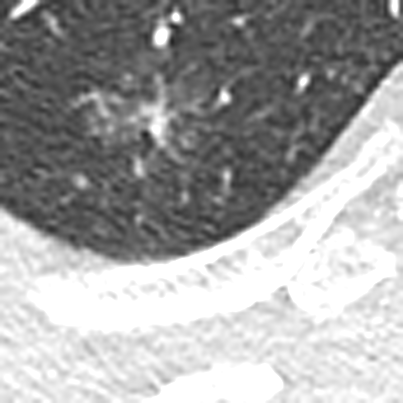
CT of the lungs, magnified transverse slice, lung window.
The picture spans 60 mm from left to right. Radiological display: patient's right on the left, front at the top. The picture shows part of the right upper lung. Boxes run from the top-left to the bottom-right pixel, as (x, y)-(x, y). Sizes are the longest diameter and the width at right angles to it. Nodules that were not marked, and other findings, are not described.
- Findings: There is a subsolid pulmonary nodule in the right upper lung, measuring about 10 by 7 mm.
- Position: (136, 80)-(182, 144).